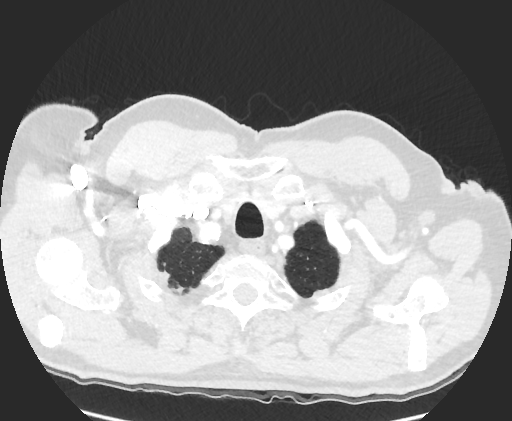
CT of the chest with intravenous contrast, six axial slices from top to bottom, lung window.
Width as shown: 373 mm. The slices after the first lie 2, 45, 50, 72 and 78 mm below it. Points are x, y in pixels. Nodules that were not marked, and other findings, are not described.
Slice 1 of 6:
Three nodules are seen on this slice. (1) 0.3 x 0.3 cm nodule in the right upper lung, posterior, in contact with the chest wall pleura, at (164, 264). (2) Solid lesion, 1.1 x 0.7 cm, in the right upper lobe, posterior, at (165, 276). (3) Nodule, 0.6 x 0.6 cm, in the upper zone of the right lung, posteriorly, abutting the pleura, at (180, 290).
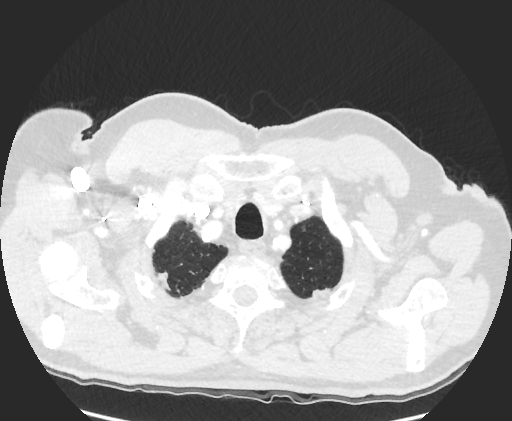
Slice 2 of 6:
This slice shows two pulmonary nodules. (1) Solid lesion, 1.7 x 0.9 cm, in the right upper lobe, posterior, against the costal pleura, at (163, 278). (2) Solid lesion, 1.4 x 0.5 cm, in the left upper lobe, posteriorly, at (317, 292).
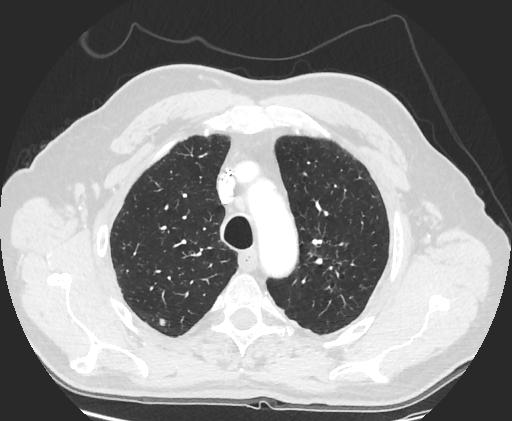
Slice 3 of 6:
There is a solid nodule in the right upper lung, posteriorly, close to the pleura, measuring about 0.7 x 0.5 cm. It lies at (162, 322).
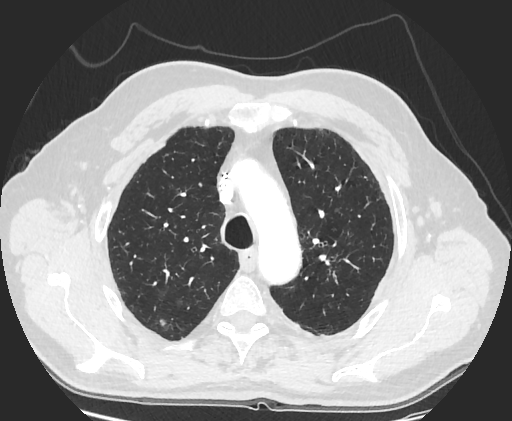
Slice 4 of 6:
Solid nodule in the upper zone of the right lung, posterior, about 0.6 x 0.5 cm. Position: (163, 323).
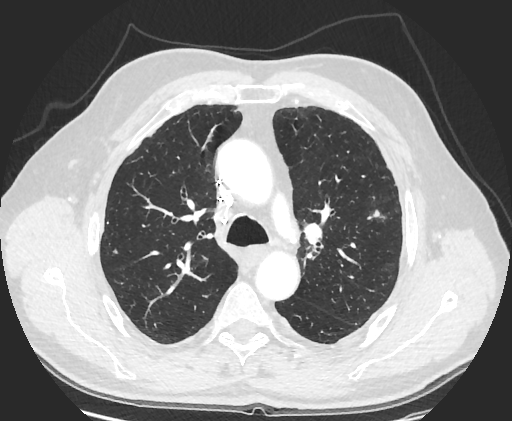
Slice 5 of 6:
There are two pulmonary nodules on this slice. (1) 0.4 x 0.4 cm nodule in the upper zone of the right lung, close to the pleura, at (115, 251). (2) 0.6 x 0.6 cm nodule in the upper zone of the left lung, surrounded by aerated lung, at (377, 214).
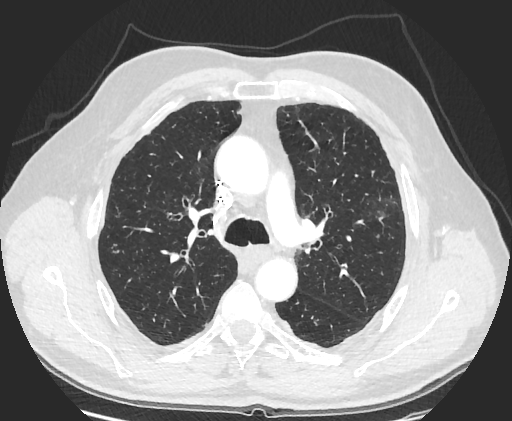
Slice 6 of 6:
Nodule in the left lung, about 0.4 x 0.2 cm. It is larger on the slices below. Position: (378, 236).
Conclusion: Multiple pulmonary nodules in both lungs.